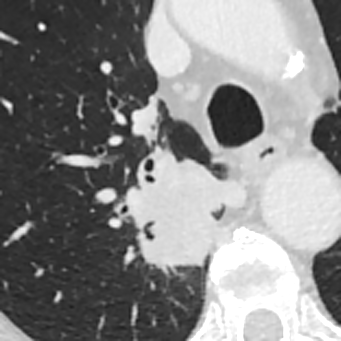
CT of the lungs, magnified axial image, lung window (level -450, width 1500 HU).
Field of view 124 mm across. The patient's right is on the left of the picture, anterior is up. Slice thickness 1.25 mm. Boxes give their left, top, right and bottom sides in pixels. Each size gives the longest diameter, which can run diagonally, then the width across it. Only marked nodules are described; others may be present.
This slice shows two pulmonary lesions. (1) Solid nodule, 1.8 x 1.0 cm, abutting the mediastinal or hilar structures, within left=133, top=98, right=159, bottom=146. (2) Solid mass, 4.6 x 4.0 cm, abutting the mediastinal or hilar structures, within left=127, top=149, right=233, bottom=266.